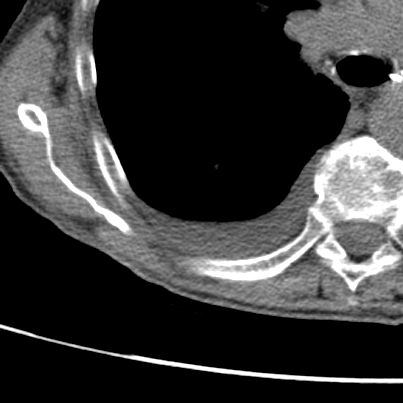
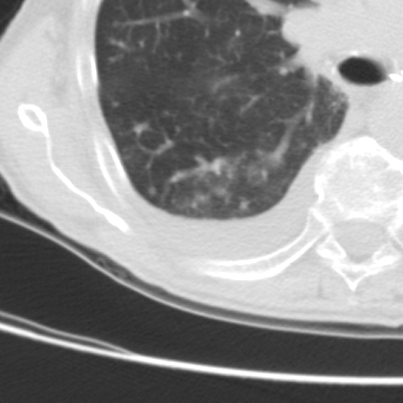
CT of the lungs, enlarged axial slice, mediastinal window, then lung window.
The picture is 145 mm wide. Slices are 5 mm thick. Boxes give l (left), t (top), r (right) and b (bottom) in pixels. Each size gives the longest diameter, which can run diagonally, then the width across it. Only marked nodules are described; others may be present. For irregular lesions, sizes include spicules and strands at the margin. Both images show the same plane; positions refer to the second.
Description: This slice shows at least eight nodules. (1) 3 mm nodule, close to the pleura, within l=113, t=102, r=119, b=108. (2) 6 by 4 mm nodule, peripheral, within l=133, t=122, r=149, b=133. (3) Nodule, 4 mm, peripheral, within l=148, t=185, r=156, b=195. (4) 6 by 4 mm nodule, peripheral, within l=191, t=192, r=204, b=207. (5) 26 by 10 mm irregular nodule or cluster of touching nodules, peripheral, within l=172, t=157, r=240, b=181. (6) Lesion, 5 mm, close to the pleura, within l=213, t=187, r=227, b=197. (7) Nodule, 3 mm, close to the pleura, within l=241, t=201, r=249, b=208. (8) 15 by 8 mm nodule, subpleural, within l=246, t=153, r=282, b=184.
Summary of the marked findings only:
Multiple pulmonary nodules, up to 26 mm here.